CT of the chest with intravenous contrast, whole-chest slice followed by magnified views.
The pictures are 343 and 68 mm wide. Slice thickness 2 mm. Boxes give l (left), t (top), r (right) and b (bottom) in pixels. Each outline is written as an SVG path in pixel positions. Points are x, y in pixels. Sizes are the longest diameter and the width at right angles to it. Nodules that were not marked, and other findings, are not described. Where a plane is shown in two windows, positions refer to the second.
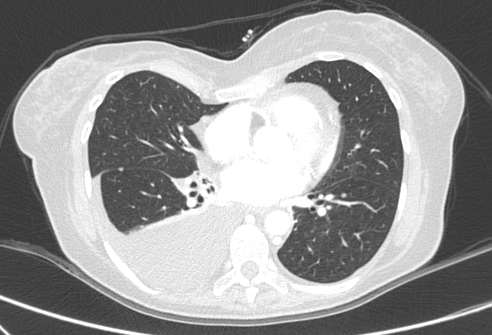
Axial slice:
Two nodules are seen on this slice. (1) Nodule, 0.3 x 0.3 cm, in the right lung, at (121, 168). (2) 0.5 x 0.5 cm nodule in the left lower lobe, surrounded by aerated lung, within l=340, t=192, r=346, b=198.
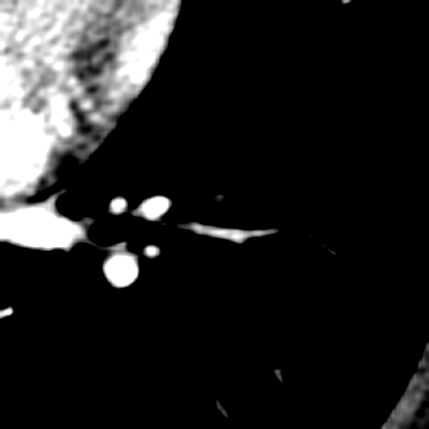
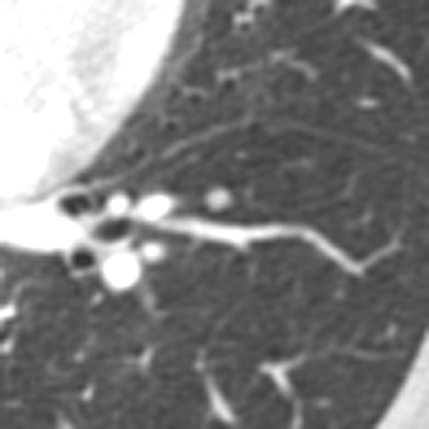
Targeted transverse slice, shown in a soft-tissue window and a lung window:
A nodule is seen in the left lower lobe, away from the chest wall; it measures about 0.5 x 0.5 cm on this slice. Its outline runs through M212 184L202 190L201 201L210 212L221 213L231 202V191Z.
Summary: These slices show multiple nodules in both lungs.